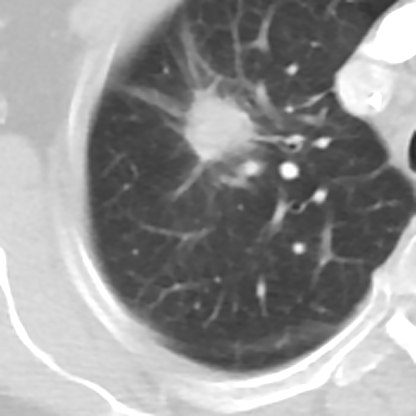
Thoracic CT, enlarged transverse slice, lung window (level -450, width 1500 HU).
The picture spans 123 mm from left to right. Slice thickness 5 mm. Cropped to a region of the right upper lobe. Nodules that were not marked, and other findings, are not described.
{"findings": "A solid nodule is seen in the right upper lobe; it measures about 19 x 18 mm on this slice."}